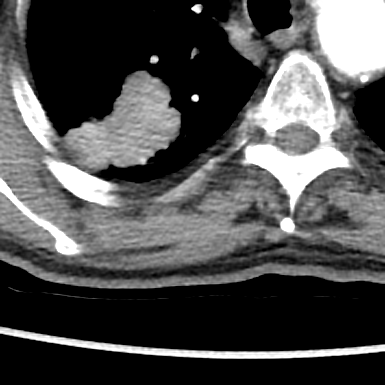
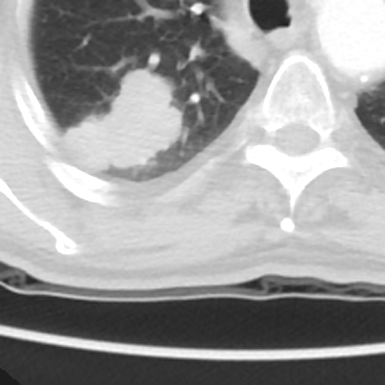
Thoracic CT, enlarged axial slice, shown in a soft-tissue window and a lung window.
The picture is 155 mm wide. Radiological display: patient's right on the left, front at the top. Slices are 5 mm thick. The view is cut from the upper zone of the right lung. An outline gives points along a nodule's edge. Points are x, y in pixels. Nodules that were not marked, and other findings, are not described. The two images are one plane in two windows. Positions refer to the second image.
Findings: There is a solid lung mass in the upper zone of the right lung, in contact with the chest wall pleura, measuring about 52 by 35 mm. It is of uniform soft-tissue density and hides the vessels within it. It is of soft-tissue attenuation, about 30 HU. Outline: (174, 77) (143, 68) (126, 74) (104, 111) (93, 113) (65, 132) (63, 141) (71, 155) (89, 169) (101, 173) (152, 164) (182, 138) (184, 110) (171, 104).
Conclusion: Right upper lung: solid lung mass, 52 mm.